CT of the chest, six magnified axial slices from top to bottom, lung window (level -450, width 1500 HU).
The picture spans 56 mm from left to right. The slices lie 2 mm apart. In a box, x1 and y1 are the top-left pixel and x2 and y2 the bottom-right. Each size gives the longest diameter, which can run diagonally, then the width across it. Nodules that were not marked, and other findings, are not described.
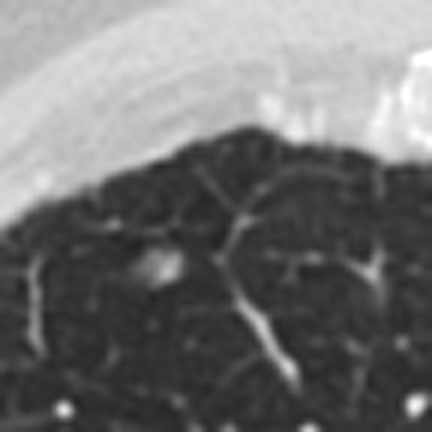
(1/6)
This slice shows a nodule of about 8 x 6 mm in the lung. This slice passes near its upper edge. Its bounding box is x1=126 y1=246 x2=185 y2=287.
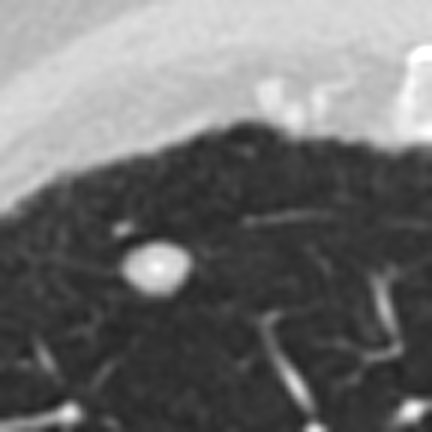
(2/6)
This slice shows a nodule of about 9 mm in the lung. Position: x1=126 y1=246 x2=191 y2=305.
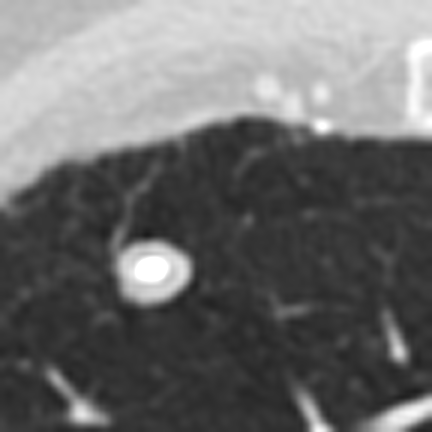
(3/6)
This slice shows a nodule of about 11 x 9 mm in the lung. It lies within x1=114 y1=240 x2=191 y2=317.
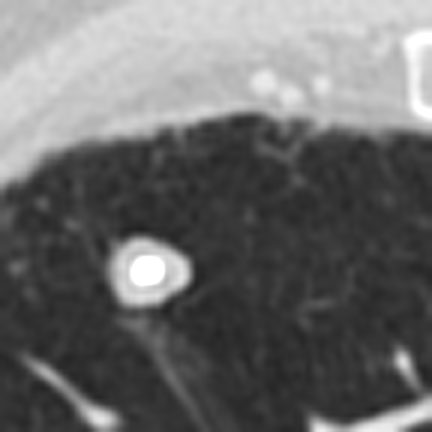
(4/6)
A nodule is seen in the lung; it measures about 12 x 11 mm on this slice. Position: x1=108 y1=234 x2=197 y2=311.
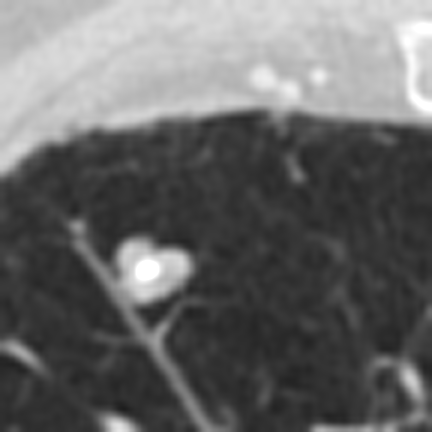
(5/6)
A nodule is seen in the lung; it measures about 11 x 9 mm on this slice. It lies within x1=114 y1=234 x2=197 y2=305.
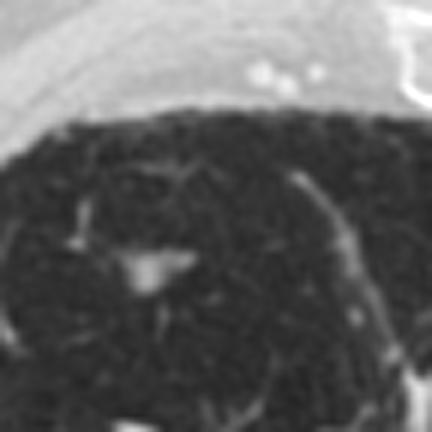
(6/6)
There is a nodule in the lung, measuring about 10 x 8 mm. Position: x1=120 y1=246 x2=197 y2=299.
Conclusion: Nodule in the lung. It has a volume of about 770 mm³ and a craniocaudal extent of 12 mm.